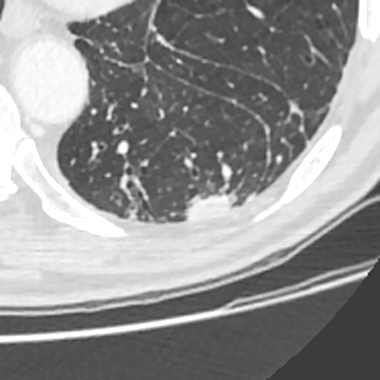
CT of the chest, axial image, magnified, lung window (level -600, width 1600 HU).
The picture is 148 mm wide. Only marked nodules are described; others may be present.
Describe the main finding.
A solid lesion is seen in the lung; it measures about 17 by 9 mm on this slice.